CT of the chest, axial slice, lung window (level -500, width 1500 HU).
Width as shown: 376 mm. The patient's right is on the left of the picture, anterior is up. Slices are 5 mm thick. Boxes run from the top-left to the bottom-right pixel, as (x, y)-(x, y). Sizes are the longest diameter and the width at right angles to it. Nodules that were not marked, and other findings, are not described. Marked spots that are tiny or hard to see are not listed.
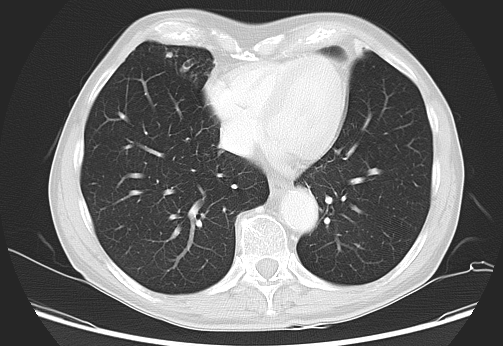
- Findings: At least two nodules are seen on this slice. (1) Lesion, 0.5 x 0.4 cm, in the right lung, anterior, within (165, 52)-(172, 57). (2) 0.9 x 0.7 cm cluster of touching nodules or irregular nodule in the right lung, anterior, within (180, 63)-(191, 71).
- Impression: Multiple pulmonary nodules in the right lung, up to 0.9 cm here.